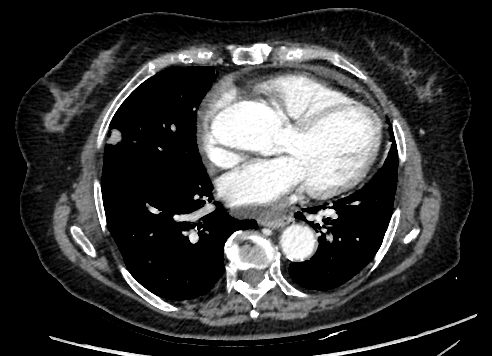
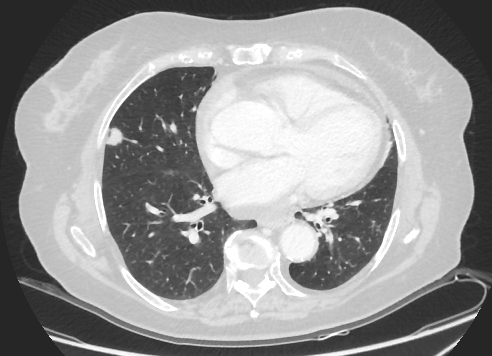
CT of the lungs, contrast-enhanced, axial slice, shown in a soft-tissue window and a lung window.
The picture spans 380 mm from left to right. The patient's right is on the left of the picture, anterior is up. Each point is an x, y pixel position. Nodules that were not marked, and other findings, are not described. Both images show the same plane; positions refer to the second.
{"findings": "Solid nodule in the right lung, against the costal pleura, about 15 by 13 mm.", "appearance": "It is of soft-tissue attenuation, about 10 HU.", "position": "(116, 137)."}